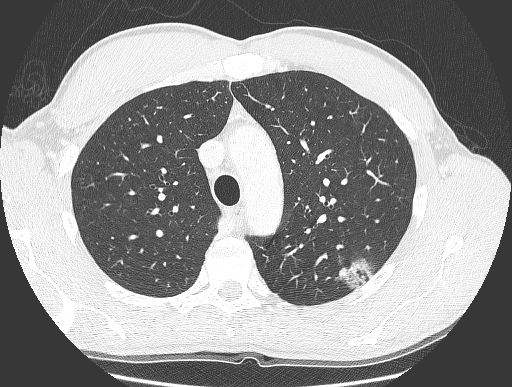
Thoracic CT, series of four axial images, cranial to caudal, lung window.
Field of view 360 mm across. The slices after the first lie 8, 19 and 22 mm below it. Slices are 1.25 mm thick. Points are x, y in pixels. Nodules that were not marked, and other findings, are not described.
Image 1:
Mass in the left upper zone, posterior, about 25 by 20 mm. It is larger on the slices below. Location on the image: (360, 273).
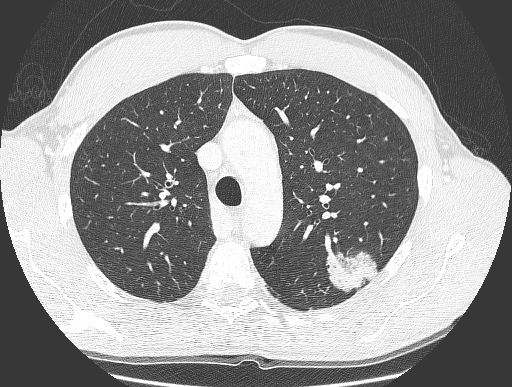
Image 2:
The mass measures about 39 by 33 mm here. Position: (346, 273).
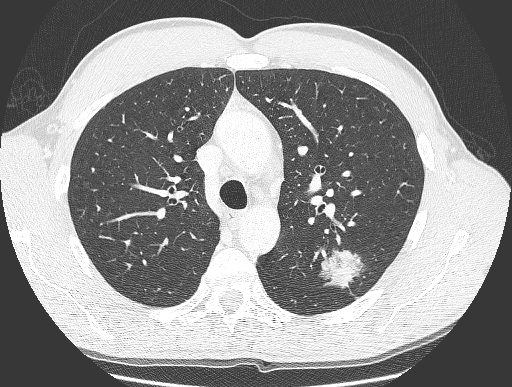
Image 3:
At this level it is about 37 by 30 mm. Location on the image: (340, 269).
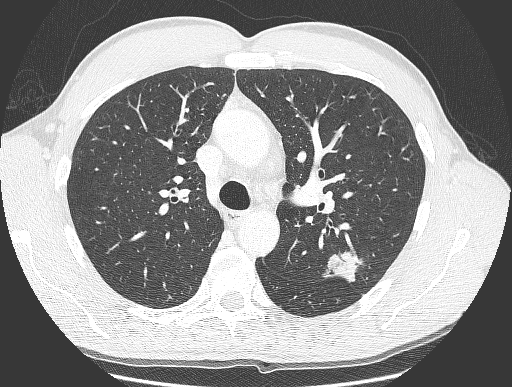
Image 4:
About 33 by 28 mm here. Location on the image: (344, 264).
Summary: Mass in the upper zone of the left lung, up to 39 mm on these images.